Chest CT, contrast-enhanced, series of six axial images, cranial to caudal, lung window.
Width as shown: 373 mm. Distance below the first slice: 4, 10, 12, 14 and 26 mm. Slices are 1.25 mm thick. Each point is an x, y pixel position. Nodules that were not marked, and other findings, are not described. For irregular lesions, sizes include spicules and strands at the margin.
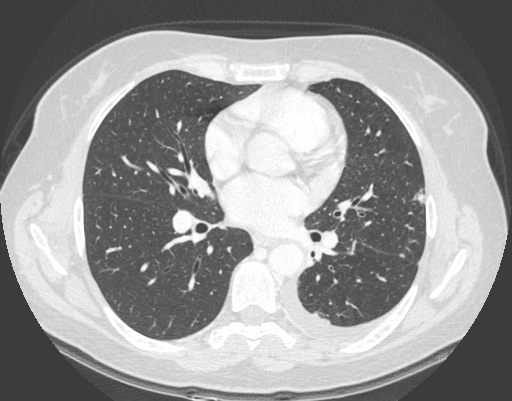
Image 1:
Two nodules are seen on this slice. (1) 0.5 x 0.4 cm nodule in the left lung, posterior, at (403, 256). (2) Solid nodule, 0.7 x 0.6 cm, in the left lung, in contact with the chest wall pleura, at (421, 197).
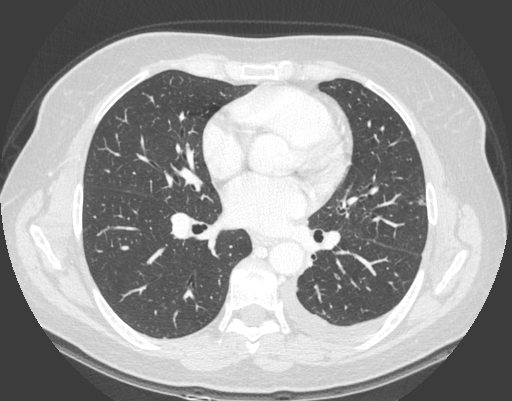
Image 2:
A solid nodule is seen in the left lung; it measures about 0.5 x 0.5 cm on this slice. Position: (421, 202).
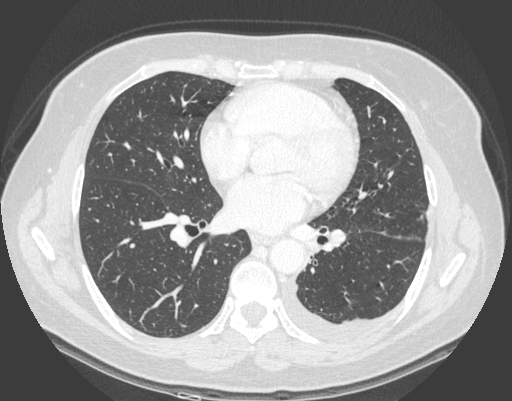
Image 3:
Nodule in the lower zone of the left lung, about 0.4 x 0.3 cm. This slice passes near its upper edge. It lies at (422, 216).
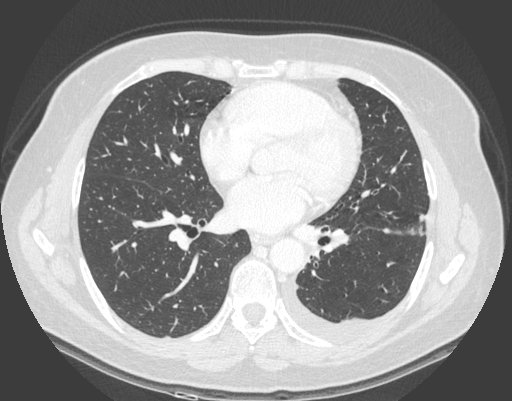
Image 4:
Two nodules are seen on this slice. (1) 0.5 x 0.4 cm nodule in the lower zone of the left lung, away from the chest wall, at (386, 231). (2) 0.6 x 0.4 cm nodule in the left lower lung, against the costal pleura, at (422, 216).
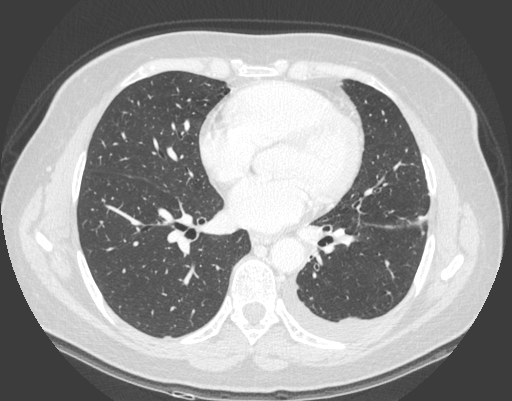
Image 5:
Two nodules are seen on this slice. (1) Nodule, 0.6 x 0.5 cm, in the lower zone of the left lung, abutting the pleura, at (422, 219). (2) Nodule, 0.4 x 0.3 cm, in the lower zone of the left lung, at (424, 232).
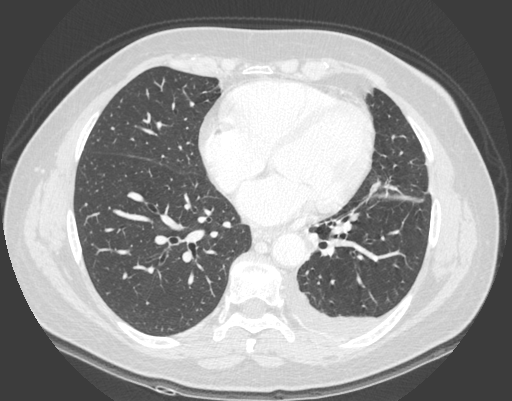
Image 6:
Irregular nodule or cluster of touching nodules in the left lower lung, about 2.1 x 1.1 cm. This slice passes near its upper edge. Location on the image: (377, 185).
Summary: These slices show multiple nodules in the left lung.